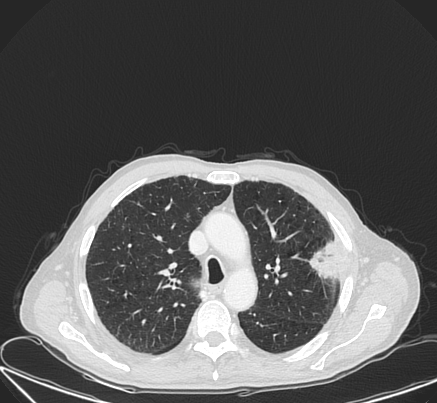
Thoracic CT, contrast-enhanced, axial slice, lung window (level -500, width 1500 HU).
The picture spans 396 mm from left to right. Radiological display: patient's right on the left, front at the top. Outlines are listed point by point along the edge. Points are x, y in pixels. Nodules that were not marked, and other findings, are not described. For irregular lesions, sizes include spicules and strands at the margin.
FINDINGS: A lobulated or irregular solid mass is seen in the left upper lobe, abutting the pleura; it measures about 58 by 40 mm on this slice. Its outline runs through 331,228 336,240 309,262 320,277 337,277 341,294 345,279 352,274 352,257.
Conclusion: Solid mass in the left upper lobe, 58 mm. A lung mass over 3 cm is treated as cancer until proven otherwise and usually needs PET/CT and tissue sampling.